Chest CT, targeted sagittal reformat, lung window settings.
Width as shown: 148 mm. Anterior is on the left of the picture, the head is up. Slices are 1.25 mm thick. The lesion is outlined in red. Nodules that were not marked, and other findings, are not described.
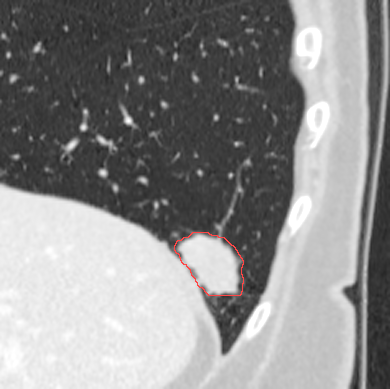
There is a solid nodule in the lung, measuring about 30 by 19 mm. It is of uniform soft-tissue density and hides the vessels within it.